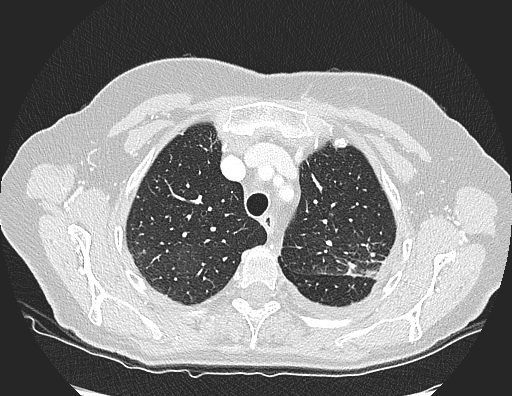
Chest CT with intravenous contrast, axial slice, lung window (level -500, width 1500 HU).
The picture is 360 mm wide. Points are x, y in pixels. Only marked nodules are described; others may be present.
On this image: Nodule in the upper zone of the right lung, abutting the pleura, about 0.2 x 0.2 cm. It lies at (138, 197).
Summary: Upper zone of the right lung: nodule, 0.2 cm in average diameter.